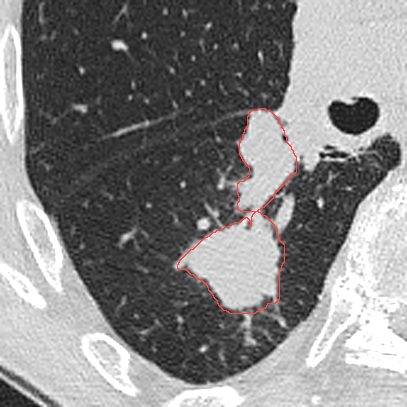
Thoracic CT, transverse slice, magnified, lung window (level -450, width 1500 HU).
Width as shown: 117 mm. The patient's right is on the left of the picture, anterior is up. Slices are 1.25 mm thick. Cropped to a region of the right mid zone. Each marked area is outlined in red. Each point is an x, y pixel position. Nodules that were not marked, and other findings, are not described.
Description: This slice shows two pulmonary lesions. (1) Solid lung mass, 31 by 28 mm, in the right mid zone, at (241, 265). (2) Solid nodule, 30 by 17 mm, in the right mid zone, at (264, 148).
Summary: Multiple pulmonary lesions, up to 31 mm here.